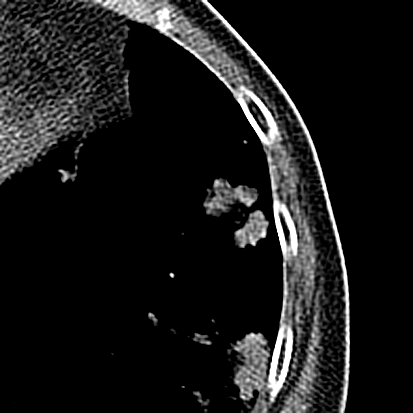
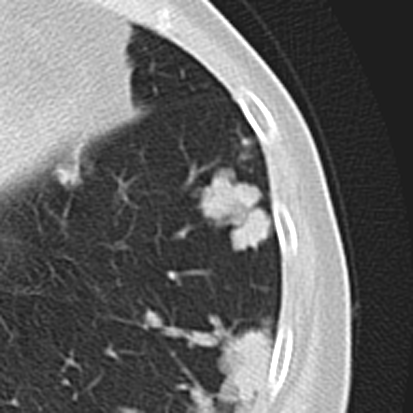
CT of the lungs, transverse slice, magnified, mediastinal window, then lung window.
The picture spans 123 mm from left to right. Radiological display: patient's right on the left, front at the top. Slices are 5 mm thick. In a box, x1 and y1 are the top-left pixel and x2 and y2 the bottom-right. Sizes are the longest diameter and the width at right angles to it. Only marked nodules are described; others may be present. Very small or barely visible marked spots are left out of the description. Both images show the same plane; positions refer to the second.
FINDINGS: At least two nodules are seen on this slice. (1) 9 mm nodule, within x1=56 y1=163 x2=81 y2=188. (2) 27 x 20 mm solid nodule, within x1=200 y1=168 x2=272 y2=253.
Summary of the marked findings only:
Multiple pulmonary nodules, up to 27 mm here.